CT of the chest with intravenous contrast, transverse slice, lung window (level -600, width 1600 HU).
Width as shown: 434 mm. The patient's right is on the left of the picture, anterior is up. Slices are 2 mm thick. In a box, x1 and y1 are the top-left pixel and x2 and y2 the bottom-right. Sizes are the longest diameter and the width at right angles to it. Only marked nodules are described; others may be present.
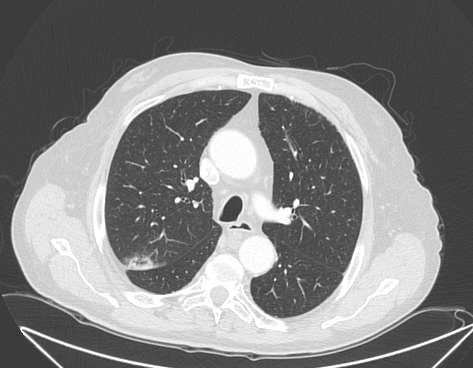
Description: A pulmonary nodule is seen in the right upper zone, posteriorly; it measures about 3.2 x 1.4 cm on this slice. Position: x1=128 y1=255 x2=162 y2=269.